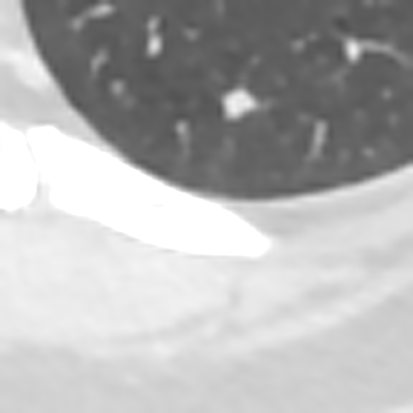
CT of the chest, targeted axial slice, lung window.
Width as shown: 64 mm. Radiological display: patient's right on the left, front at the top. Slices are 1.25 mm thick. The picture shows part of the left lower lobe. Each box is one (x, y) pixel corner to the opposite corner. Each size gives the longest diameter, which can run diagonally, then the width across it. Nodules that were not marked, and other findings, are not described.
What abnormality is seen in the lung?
There is a nodule in the left lower lobe, measuring about 0.5 x 0.5 cm.
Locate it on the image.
It lies within (224, 92) to (257, 123).